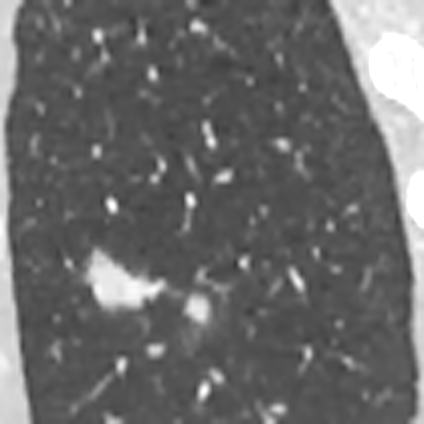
Chest CT, coronal reformat, magnified, lung window settings.
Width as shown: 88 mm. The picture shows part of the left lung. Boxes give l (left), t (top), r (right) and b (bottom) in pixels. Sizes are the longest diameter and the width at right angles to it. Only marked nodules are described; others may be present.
- Findings: There are two pulmonary nodules on this plane. (1) Solid pulmonary nodule, 1.6 x 1.1 cm, in the left lung, within l=89, t=248, r=154, b=308. (2) 0.6 x 0.5 cm solid pulmonary nodule in the left lung, within l=189, t=297, r=210, b=320.
- Impression: Two pulmonary nodules, the largest 1.6 cm on this plane.